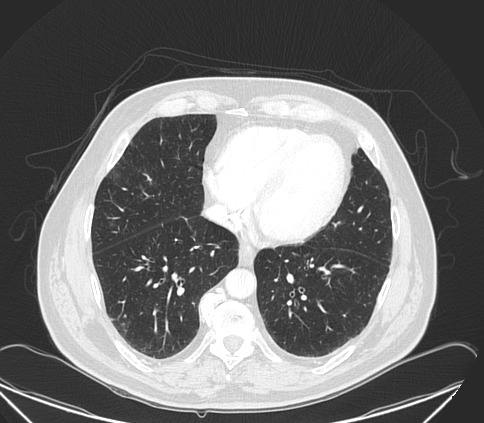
Thoracic CT, contrast-enhanced, axial image, lung window settings.
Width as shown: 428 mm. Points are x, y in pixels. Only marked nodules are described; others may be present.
A nodule is seen in the right lower zone, posterior; it measures about 4 mm on this slice. Position: (125, 316).